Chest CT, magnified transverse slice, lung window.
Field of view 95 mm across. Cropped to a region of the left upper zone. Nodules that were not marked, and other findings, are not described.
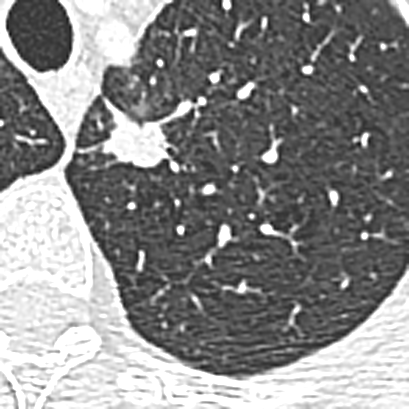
Description: A solid pulmonary nodule is seen in the left upper lung; it measures about 15 by 11 mm on this slice. It is dense throughout, with no ground-glass part.